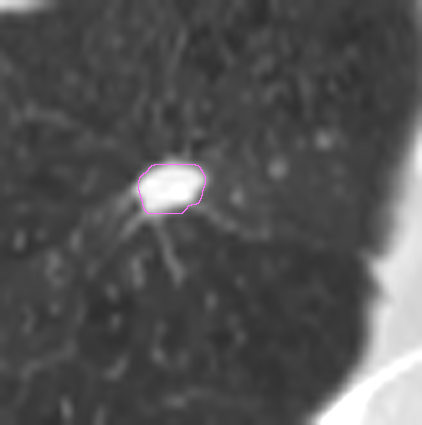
CT of the chest, targeted sagittal reformatted image, lung window.
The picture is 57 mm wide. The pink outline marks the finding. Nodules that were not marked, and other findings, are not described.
- Findings: A solid nodule is seen in the lung; it measures about 9 x 7 mm on this plane.
- Appearance: It is dense throughout, with no ground-glass part.
- Impression: Solid nodule in the lung, 9 mm.